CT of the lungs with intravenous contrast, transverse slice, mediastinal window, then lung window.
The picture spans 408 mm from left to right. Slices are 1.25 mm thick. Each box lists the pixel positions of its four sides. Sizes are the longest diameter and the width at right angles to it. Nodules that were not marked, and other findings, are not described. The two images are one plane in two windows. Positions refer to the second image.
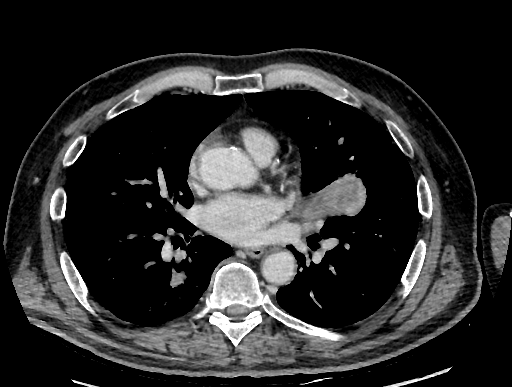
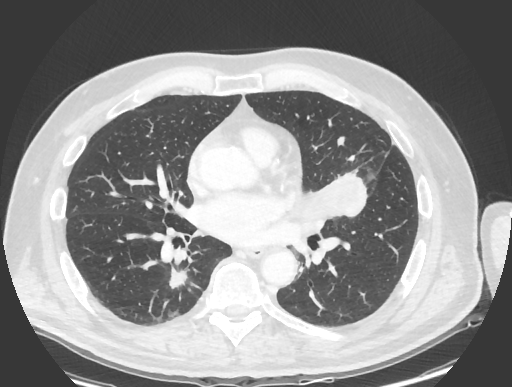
There is a solid mass in the left lung, measuring about 59 x 39 mm. On the soft-tissue window it remains visible, about 40 HU. It lies within left=301, top=169, right=367, bottom=220.